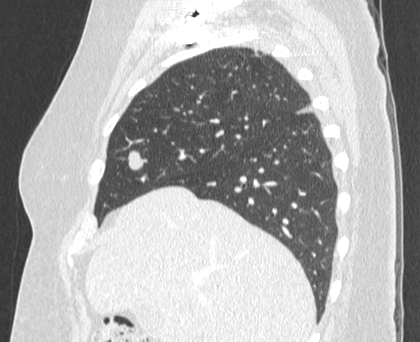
Thoracic CT with intravenous contrast, sagittal reformat, lung window (level -600, width 1500 HU).
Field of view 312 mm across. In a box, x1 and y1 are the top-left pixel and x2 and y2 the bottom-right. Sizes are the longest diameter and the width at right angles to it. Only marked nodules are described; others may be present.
On this image: Solid nodule in the lung, anterior, about 1.6 x 1.2 cm. It is dense throughout, with no ground-glass part. Its bounding box is x1=128 y1=151 x2=143 y2=170.
Conclusion: 1.6 cm solid nodule in the lung.